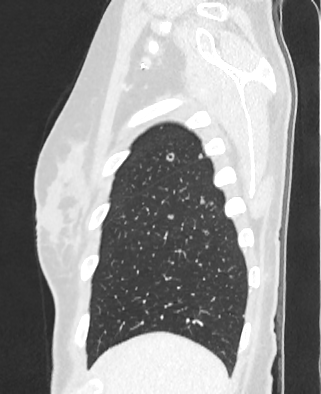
CT of the lungs with intravenous contrast, sagittal reformatted image, lung window settings.
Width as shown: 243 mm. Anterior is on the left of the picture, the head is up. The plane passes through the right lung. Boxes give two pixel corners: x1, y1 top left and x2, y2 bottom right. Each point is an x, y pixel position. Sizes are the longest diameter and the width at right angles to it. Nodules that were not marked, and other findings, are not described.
Four nodules are seen on this plane. (1) Lesion, 0.8 x 0.7 cm, in the right mid zone, within x1=166 y1=153 x2=175 y2=161. (2) Nodule, 0.5 x 0.4 cm, in the right lung, within x1=168 y1=214 x2=174 y2=218. (3) Nodule, 0.3 x 0.3 cm, in the mid zone of the right lung, at (200, 156). (4) Nodule, 0.5 x 0.5 cm, in the right mid lung, at (202, 201).